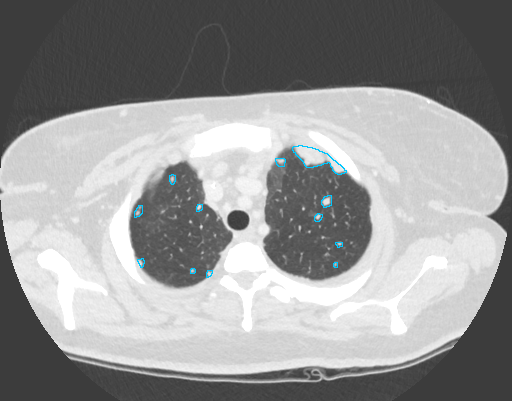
CT of the chest, contrast-enhanced, axial image, lung window settings.
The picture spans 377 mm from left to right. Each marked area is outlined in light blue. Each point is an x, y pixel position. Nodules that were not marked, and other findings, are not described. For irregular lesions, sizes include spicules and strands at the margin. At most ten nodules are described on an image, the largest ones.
This slice shows at least 12 lesions. (1) 0.9 x 0.4 cm lung nodule in the right upper lung, subpleural, at (139, 210). (2) 0.5 x 0.4 cm lung nodule in the upper zone of the right lung, posterior, abutting the pleura, at (141, 262). (3) 0.6 x 0.4 cm lung nodule in the upper zone of the right lung, anterior, subpleural, at (172, 178). (4) Lung nodule, 0.5 x 0.3 cm, in the right upper lung, at (199, 207). (5) Lung nodule, 0.5 x 0.3 cm, in the right upper zone, posteriorly, abutting the mediastinal or hilar structures, at (209, 272). (6) 0.7 x 0.5 cm lung nodule in the upper zone of the left lung, anterior, at (280, 162). (7) 4.2 x 1.4 cm group of merging nodules or irregular mass in the upper zone of the left lung, anterior, abutting the pleura, at (311, 157). (8) Lung nodule, 0.6 x 0.4 cm, in the left upper lung, at (318, 217). (9) Lung nodule, 0.9 x 0.6 cm, in the left upper lung, away from the chest wall, at (327, 200). (10) 0.4 x 0.3 cm lung nodule in the upper zone of the left lung, posterior, at (339, 244).